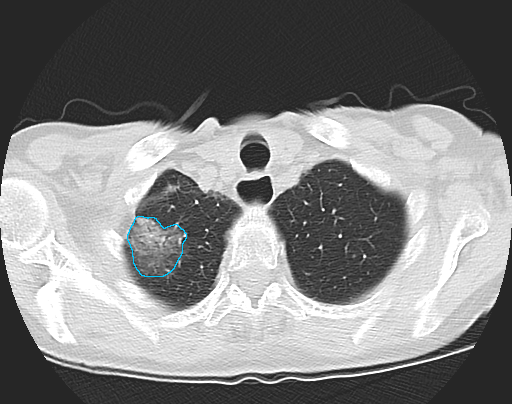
Thoracic CT, non-contrast, axial image at the level of the upper lung zones, lung window (level -500, width 1500 HU).
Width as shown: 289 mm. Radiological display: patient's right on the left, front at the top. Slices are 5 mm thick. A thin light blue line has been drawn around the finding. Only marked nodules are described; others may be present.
A mass is seen in the upper zone of the right lung; it measures about 36 by 33 mm on this slice.